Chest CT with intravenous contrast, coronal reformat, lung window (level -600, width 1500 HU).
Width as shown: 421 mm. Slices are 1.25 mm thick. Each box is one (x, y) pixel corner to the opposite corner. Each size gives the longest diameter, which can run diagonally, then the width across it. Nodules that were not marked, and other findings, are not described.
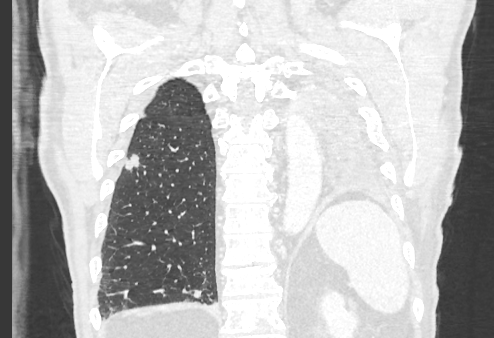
FINDINGS: This plane shows a solid nodule of about 16 by 13 mm in the right lung. Location on the image: (124, 155) to (139, 169).
Summary: Solid nodule in the right lung, 16 mm.